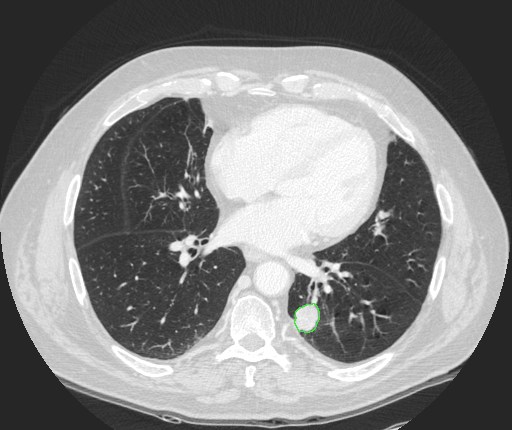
Chest CT, axial slice, lung window.
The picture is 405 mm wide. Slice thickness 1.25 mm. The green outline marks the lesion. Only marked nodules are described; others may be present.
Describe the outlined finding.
A solid nodule is seen in the left lung, posteriorly; it measures about 2.4 x 1.9 cm on this slice.